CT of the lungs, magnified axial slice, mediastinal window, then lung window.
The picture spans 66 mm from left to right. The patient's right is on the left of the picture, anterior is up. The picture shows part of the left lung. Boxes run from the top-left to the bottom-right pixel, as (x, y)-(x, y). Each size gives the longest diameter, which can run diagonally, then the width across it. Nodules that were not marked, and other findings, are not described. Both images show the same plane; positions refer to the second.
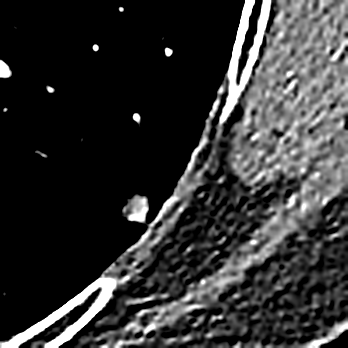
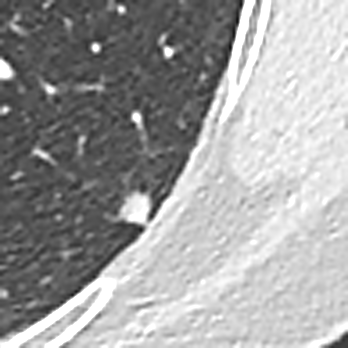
Description: This slice shows a solid nodule of about 0.7 x 0.6 cm in the left lung, abutting the pleura. Position: (119, 190)-(150, 231).
Conclusion: Left lung: solid nodule, 0.7 cm.